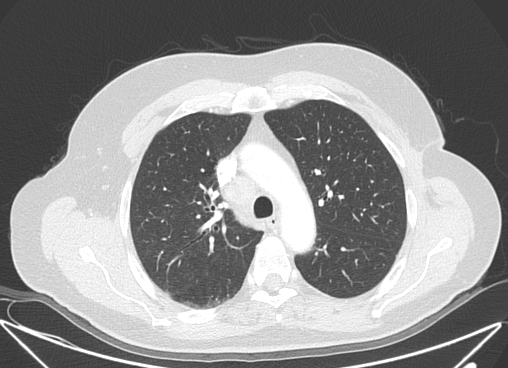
Chest CT, contrast-enhanced, series of six axial images, cranial to caudal, lung window settings.
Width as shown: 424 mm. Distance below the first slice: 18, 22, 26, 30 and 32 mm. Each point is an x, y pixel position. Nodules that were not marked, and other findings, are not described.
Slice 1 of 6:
No marked nodule on this slice.
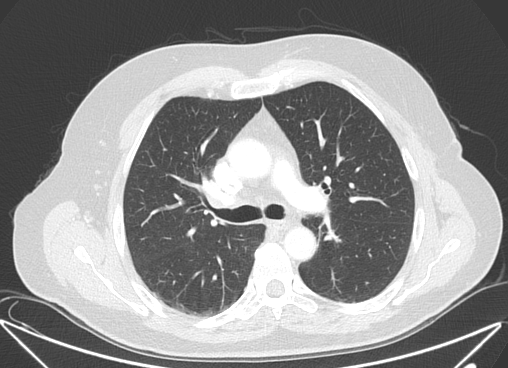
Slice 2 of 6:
No nodule is marked on this slice.
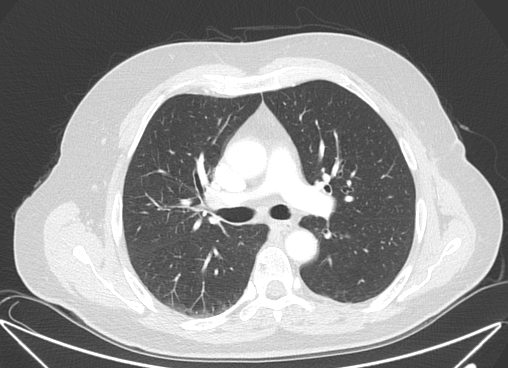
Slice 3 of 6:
A solid nodule is seen in the left mid zone; it measures about 5 by 2 mm on this slice. It is larger on the slices below. Position: (346, 236).
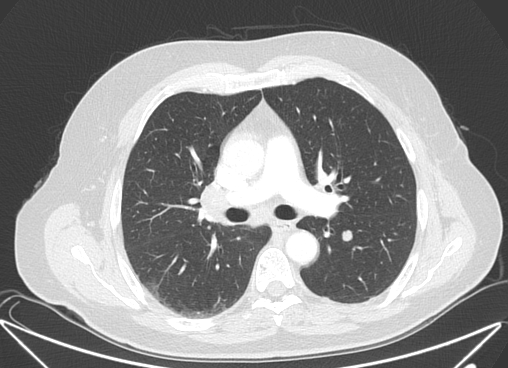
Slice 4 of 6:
Rounded solid nodule in the mid zone of the left lung, surrounded by aerated lung, about 11 by 10 mm. It is dense throughout, with no ground-glass part. It lies at (347, 236).
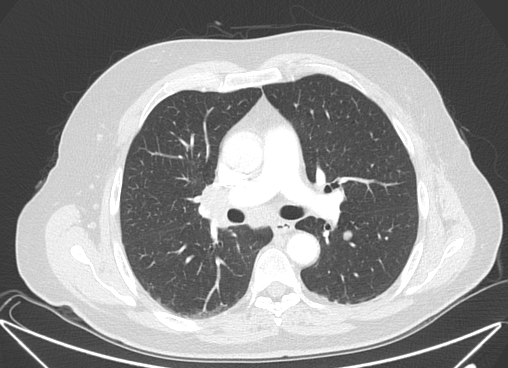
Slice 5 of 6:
There is a solid nodule in the left mid lung, away from the chest wall, measuring about 10 by 9 mm. Location on the image: (348, 235).
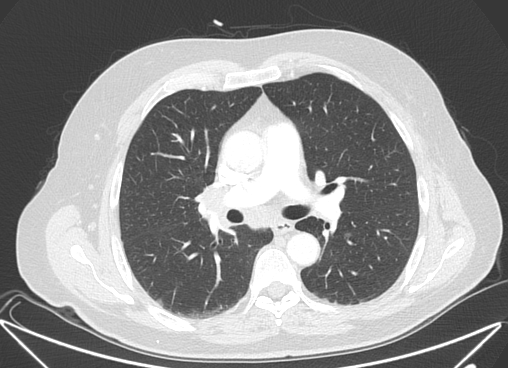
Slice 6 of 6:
A solid nodule is seen in the left mid lung; it measures about 6 by 4 mm on this slice. This slice passes near its lower edge. It lies at (348, 234).
Impression: Solid nodule in the left mid zone. It is 11 by 10 mm at its widest and spans 11 mm craniocaudally.